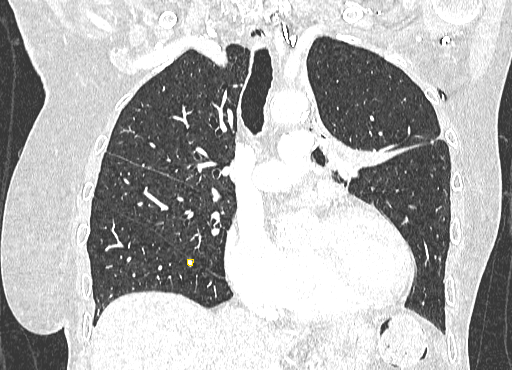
CT of the lungs with intravenous contrast, coronal reformatted image, lung window (level -600, width 1500 HU).
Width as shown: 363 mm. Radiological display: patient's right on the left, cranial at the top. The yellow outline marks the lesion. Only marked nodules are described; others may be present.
This plane shows a nodule of about 4 mm in the right lower lung.